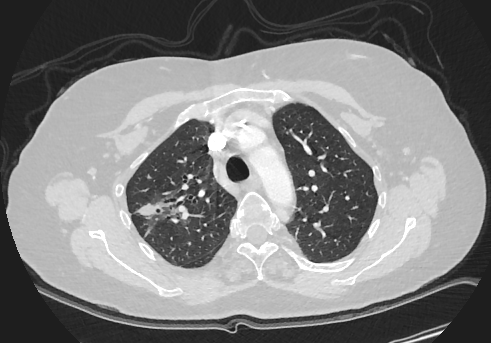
CT of the chest, contrast-enhanced, axial slice, lung window.
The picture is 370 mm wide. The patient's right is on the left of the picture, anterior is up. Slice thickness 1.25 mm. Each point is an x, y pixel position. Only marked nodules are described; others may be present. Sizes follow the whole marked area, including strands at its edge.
Findings: At least two nodules are seen on this slice. (1) 2.6 x 0.9 cm irregular nodule or cluster of touching nodules in the right upper lobe, at (151, 209). (2) 0.4 x 0.3 cm solid nodule in the right upper zone, posterior, at (189, 243).
IMPRESSION: Multiple pulmonary nodules in the right lung, up to 2.6 cm here.